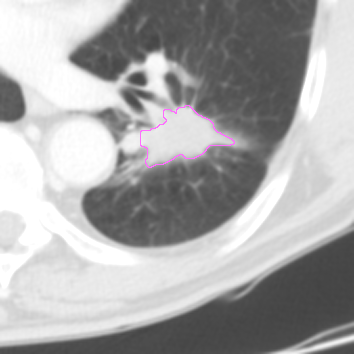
CT of the lungs, axial slice, magnified, lung window.
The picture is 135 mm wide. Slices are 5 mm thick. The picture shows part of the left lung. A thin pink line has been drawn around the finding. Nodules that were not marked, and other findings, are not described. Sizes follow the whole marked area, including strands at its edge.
On this image: An irregularly shaped solid mass is seen in the left lung; it measures about 35 by 24 mm on this slice.